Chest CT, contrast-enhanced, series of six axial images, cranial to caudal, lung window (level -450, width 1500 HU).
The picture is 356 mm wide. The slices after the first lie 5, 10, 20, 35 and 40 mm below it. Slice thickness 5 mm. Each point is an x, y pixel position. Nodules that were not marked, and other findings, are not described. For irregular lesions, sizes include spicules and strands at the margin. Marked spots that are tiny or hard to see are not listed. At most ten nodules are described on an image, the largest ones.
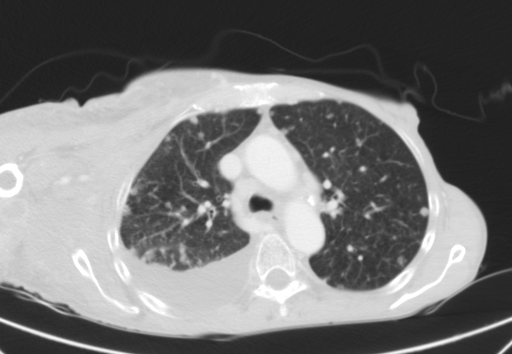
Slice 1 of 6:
Numerous pulmonary nodules are seen on this slice. (1) Lung nodule, 10 by 6 mm, in the right upper lung, in contact with the chest wall pleura, at (128, 212). (2) Lesion, 14 by 8 mm, in the right lung, at (148, 256). (3) Lung nodule, 7 by 5 mm, in the right upper lung, posterior, subpleural, at (163, 250). (4) 10 by 6 mm irregular nodule or cluster of touching nodules in the upper zone of the right lung, posteriorly, against the costal pleura, at (173, 263). (5) Lung nodule, 17 by 10 mm, in the right upper lung, posteriorly, at (184, 260). (6) 8 mm irregular nodule or cluster of touching nodules in the right upper zone, anterior, abutting the pleura, at (194, 120). (7) Lung nodule, 9 by 6 mm, anteriorly, abutting the pleura, at (260, 109). (8) 12 by 6 mm lung nodule, anteriorly, at (286, 130). (9) 7 mm lung nodule in the left upper lung, posteriorly, at (402, 260). (10) 8 mm lung nodule in the upper zone of the left lung, in contact with the chest wall pleura, at (424, 212).
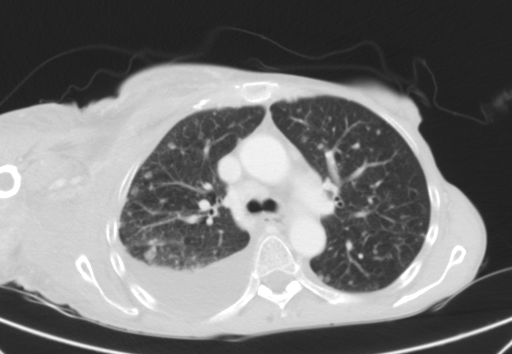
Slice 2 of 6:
Numerous pulmonary nodules are seen on this slice. (1) 4 mm lung nodule in the upper zone of the right lung, at (127, 200). (2) 18 by 9 mm irregular nodule or cluster of touching nodules in the right lung, at (150, 255). (3) 7 by 5 mm lung nodule in the right upper lung, anterior, peripheral, at (171, 146). (4) 6 by 4 mm lung nodule in the left lung, anterior, at (304, 138). (5) 5 mm lung nodule in the left lung, anterior, surrounded by aerated lung, at (319, 146). (6) Lung nodule, 9 by 6 mm, in the left lung, posterior, at (327, 278). (7) 4 mm lung nodule in the left lung, posteriorly, subpleural, at (350, 283). (8) Lung nodule, 4 mm, in the left lung, anterior, away from the chest wall, at (371, 150). (9) Lung nodule, 4 mm, in the left lung, posterior, away from the chest wall, at (376, 251). (10) 5 mm lung nodule in the left lung, anterior, subpleural, at (379, 131).
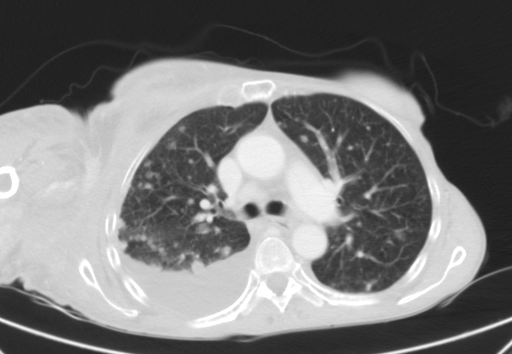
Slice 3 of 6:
This slice shows many nodules. (1) Lung nodule, 7 mm, in the right lung, posteriorly, in contact with the chest wall pleura, at (124, 244). (2) Irregular nodule or cluster of touching nodules, 29 by 10 mm, in the right lung, at (137, 238). (3) Cluster of touching nodules or irregular nodule, 16 by 11 mm, in the right lung, at (149, 174). (4) Lung nodule, 7 mm, in the upper zone of the right lung, anteriorly, peripheral, at (173, 146). (5) 10 by 7 mm lung nodule in the right lung, posteriorly, at (195, 265). (6) Lung nodule, 12 by 9 mm, in the right lung, posteriorly, away from the chest wall, at (203, 228). (7) 12 by 8 mm lung nodule in the right lung, posteriorly, at (223, 252). (8) Lung nodule, 6 mm, in the left lung, anterior, at (304, 139). (9) Lung nodule, 10 by 5 mm, in the left lung, posteriorly, against the costal pleura, at (373, 283). (10) Lung nodule, 7 mm, in the left lung, at (400, 236).
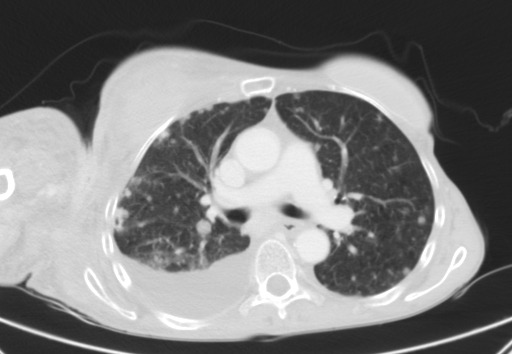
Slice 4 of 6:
This slice shows many nodules. (1) 20 by 11 mm lesion in the right lung, at (122, 214). (2) 18 by 8 mm irregular nodule or cluster of touching nodules in the right lung, at (136, 180). (3) 17 by 11 mm lesion in the right lung, at (156, 263). (4) 12 by 7 mm lung nodule in the right mid zone, anterior, in contact with the chest wall pleura, at (166, 135). (5) Lung nodule, 10 by 4 mm, in the right mid zone, away from the chest wall, at (176, 210). (6) 12 by 6 mm lung nodule in the right mid lung, anterior, abutting the pleura, at (182, 120). (7) Lung nodule, 12 by 4 mm, in the right mid zone, anterior, in contact with the chest wall pleura, at (212, 108). (8) 7 by 5 mm lung nodule in the mid zone of the left lung, anterior, against the mediastinum or hilum, at (317, 146). (9) Lung nodule, 6 mm, in the left mid zone, posteriorly, against the costal pleura, at (406, 271). (10) 7 mm lung nodule in the left mid lung, at (421, 221).
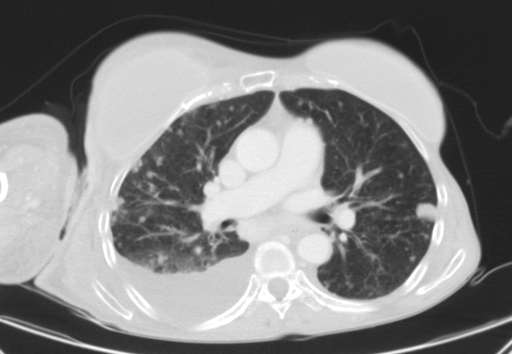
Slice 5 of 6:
Numerous pulmonary nodules are seen on this slice. (1) 22 by 8 mm cluster of touching nodules or irregular nodule in the right lung, at (120, 201). (2) 12 by 6 mm lesion in the right lung, at (138, 165). (3) 5 mm lung nodule in the right mid lung, at (141, 220). (4) 7 by 4 mm lung nodule in the right mid lung, subpleural, at (151, 174). (5) Lung nodule, 6 by 4 mm, in the right mid zone, posterior, against the costal pleura, at (151, 263). (6) 7 mm lung nodule in the right mid lung, subpleural, at (158, 160). (7) 13 by 9 mm lung nodule in the right mid zone, posterior, abutting the pleura, at (162, 259). (8) Lung nodule, 12 by 4 mm, in the right mid lung, anterior, against the costal pleura, at (212, 107). (9) 7 by 5 mm lung nodule in the mid zone of the left lung, anteriorly, abutting the mediastinal or hilar structures, at (309, 121). (10) 18 by 15 mm lung nodule in the left mid lung, abutting the pleura, at (425, 211).
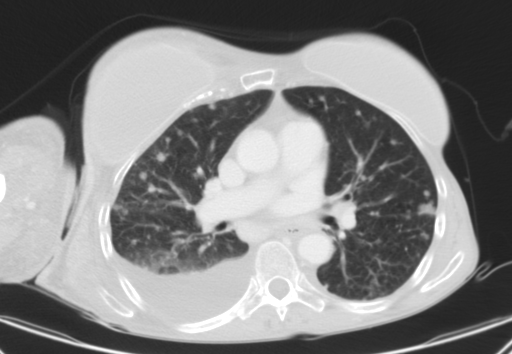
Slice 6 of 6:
This slice shows many nodules. (1) 12 by 10 mm irregular nodule or cluster of touching nodules in the right lung, at (125, 212). (2) Lung nodule, 8 by 4 mm, in the right mid zone, subpleural, at (143, 175). (3) 10 by 6 mm cluster of touching nodules or irregular nodule in the right mid zone, away from the chest wall, at (151, 188). (4) Lung nodule, 7 mm, in the right mid lung, peripheral, at (160, 157). (5) Lung nodule, 5 mm, in the right mid lung, anterior, close to the pleura, at (180, 132). (6) Lung nodule, 6 by 4 mm, in the right mid lung, anteriorly, at (213, 107). (7) 6 by 4 mm lung nodule in the mid zone of the left lung, anterior, close to the pleura, at (322, 99). (8) Lung nodule, 7 by 5 mm, in the mid zone of the left lung, subpleural, at (426, 236). (9) 6 mm lung nodule in the mid zone of the left lung, close to the pleura, at (426, 194). (10) Lung nodule, 14 by 13 mm, in the left mid lung, at (424, 208).
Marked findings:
Multiple pulmonary nodules in both lungs.